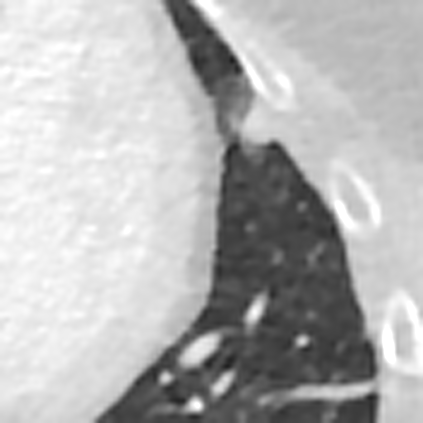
Chest CT, enlarged axial image, lung window (level -450, width 1500 HU).
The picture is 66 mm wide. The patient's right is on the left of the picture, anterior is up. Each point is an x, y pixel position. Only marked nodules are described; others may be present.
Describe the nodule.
Solid nodule in the lung, about 7 mm.
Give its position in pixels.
Location on the image: (258, 131).